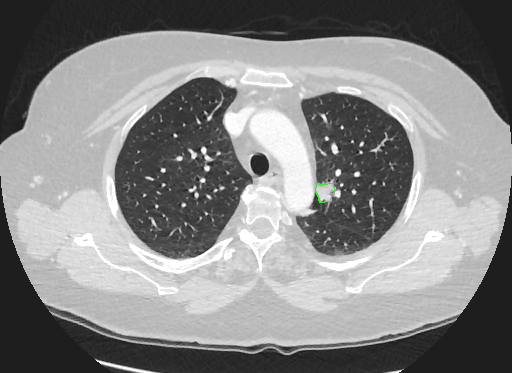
Thoracic CT, contrast-enhanced, transverse slice, lung window.
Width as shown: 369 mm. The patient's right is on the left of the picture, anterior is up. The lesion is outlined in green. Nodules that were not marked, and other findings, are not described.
There is a solid nodule in the left upper zone, measuring about 15 by 15 mm.